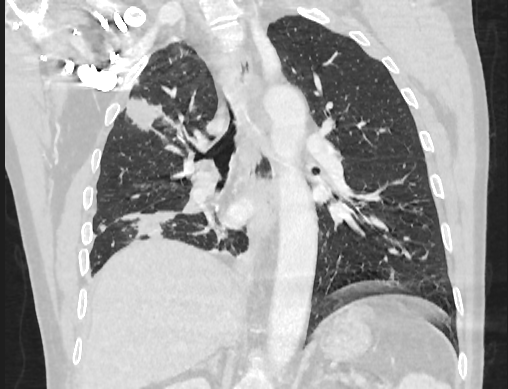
Thoracic CT with intravenous contrast, coronal reconstruction, lung window.
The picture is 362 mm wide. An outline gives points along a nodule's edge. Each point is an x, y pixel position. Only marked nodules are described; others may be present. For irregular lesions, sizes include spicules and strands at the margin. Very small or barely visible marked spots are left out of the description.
On this image: This plane shows a group of merging nodules or irregular mass of about 32 by 22 mm in the right upper lung. Its edge follows (126, 105) (125, 113) (128, 114) (128, 118) (136, 127) (142, 129) (153, 129) (153, 125) (159, 116) (168, 118) (162, 107) (149, 105) (146, 98) (141, 98) (140, 100) (131, 98).